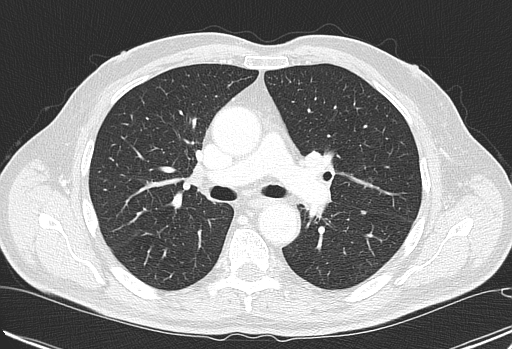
Chest CT, contrast-enhanced, series of five axial images, cranial to caudal, lung window.
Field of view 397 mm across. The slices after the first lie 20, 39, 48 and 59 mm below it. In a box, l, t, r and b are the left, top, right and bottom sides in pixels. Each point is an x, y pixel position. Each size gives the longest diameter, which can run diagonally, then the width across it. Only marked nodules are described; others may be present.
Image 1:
A lung nodule is seen in the left lung, surrounded by aerated lung; it measures about 5 mm on this slice. Position: (363, 212).
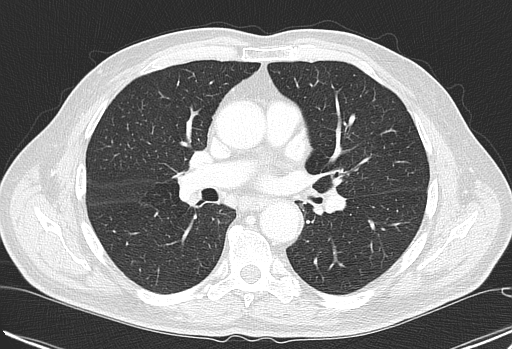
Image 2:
No nodule is marked on this slice.
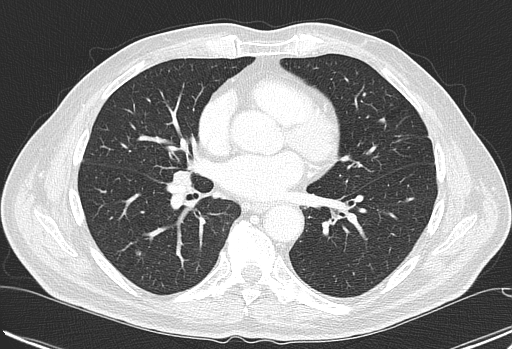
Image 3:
This slice shows a subsolid lung nodule of about 5 mm in the left lung, anteriorly. It lies within l=380, t=117, r=386, b=123.
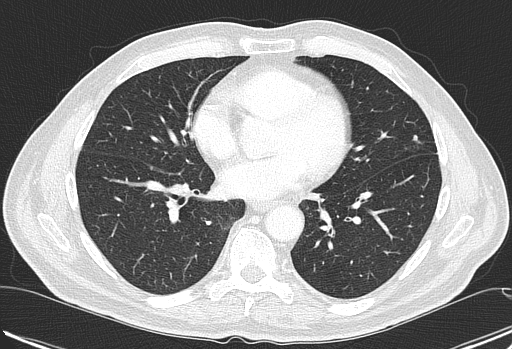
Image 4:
Solid lung nodule in the left lung, about 6 mm. Position: l=412, t=135, r=418, b=141.
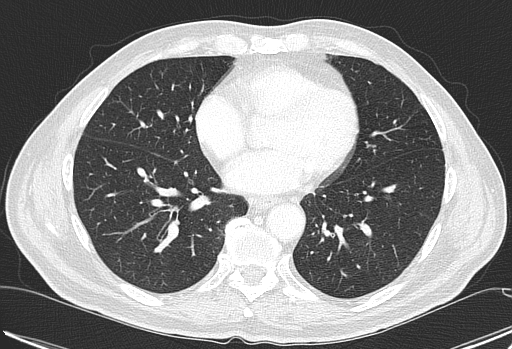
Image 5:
No nodule is marked on this slice.
Conclusion: Three nodules are seen on these slices in the left lung.